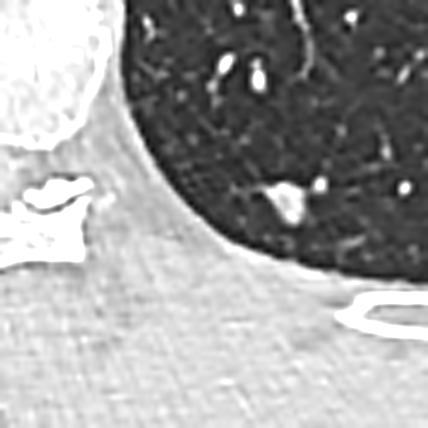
CT of the lungs, targeted axial image, lung window.
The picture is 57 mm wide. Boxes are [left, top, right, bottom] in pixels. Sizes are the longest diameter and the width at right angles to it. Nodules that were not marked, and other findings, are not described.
FINDINGS: A solid nodule is seen in the lung; it measures about 7 mm on this slice. It lies within [269, 183, 307, 230].